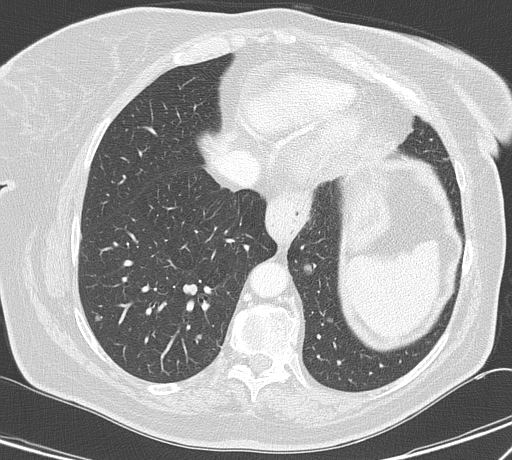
CT of the lungs, contrast-enhanced, axial image, lung window (level -600, width 1600 HU).
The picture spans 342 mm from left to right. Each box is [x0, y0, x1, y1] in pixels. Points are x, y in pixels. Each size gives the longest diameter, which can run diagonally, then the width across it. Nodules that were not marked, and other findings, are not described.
Findings: This slice shows four pulmonary nodules. (1) Nodule, 4 mm, in the right lower lung, posterior, at (98, 318). (2) 5 by 3 mm nodule in the right lower zone, posteriorly, away from the chest wall, within [195, 335, 203, 339]. (3) 6 mm solid nodule in the left basal lung, within [304, 264, 311, 271]. (4) Nodule, 5 by 3 mm, in the basal zone of the left lung, posterior, at (330, 320).
Impression: Multiple pulmonary nodules in both lungs, up to 6 mm here.